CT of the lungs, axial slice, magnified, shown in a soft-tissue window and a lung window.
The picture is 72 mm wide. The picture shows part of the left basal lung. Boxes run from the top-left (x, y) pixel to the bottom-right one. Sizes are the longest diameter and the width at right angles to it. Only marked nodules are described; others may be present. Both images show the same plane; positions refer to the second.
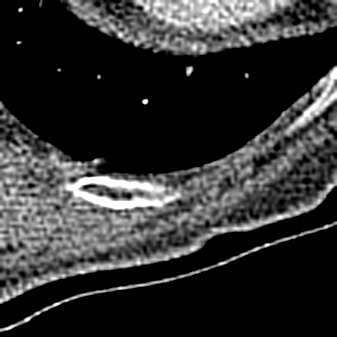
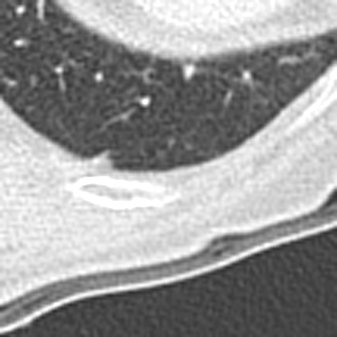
This slice shows a lung nodule of about 0.4 x 0.3 cm in the left basal zone, abutting the pleura. Position: (95, 153) to (114, 167).